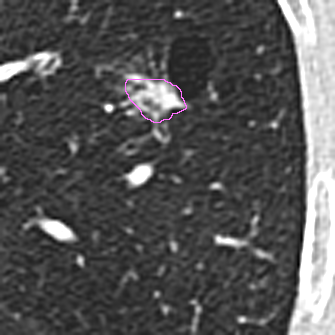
CT of the lungs, enlarged axial image, lung window (level -500, width 1500 HU).
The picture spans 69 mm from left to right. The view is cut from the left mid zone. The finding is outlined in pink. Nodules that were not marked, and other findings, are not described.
There is a part-solid lung nodule in the mid zone of the left lung, surrounded by aerated lung, measuring about 13 x 8 mm. A solid component lies within ground-glass opacity.